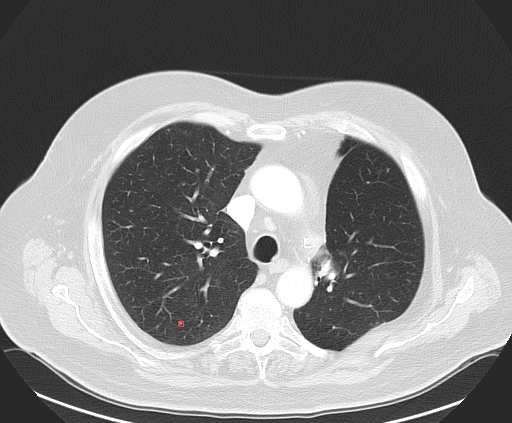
CT of the lungs with intravenous contrast, transverse slice, lung window settings.
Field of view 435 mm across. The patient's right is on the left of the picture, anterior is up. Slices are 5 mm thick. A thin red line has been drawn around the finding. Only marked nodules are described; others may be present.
{"findings": "There is a nodule in the upper zone of the right lung, posterior, surrounded by aerated lung, measuring about 4 mm.", "impression": "4 mm nodule in the right upper lung."}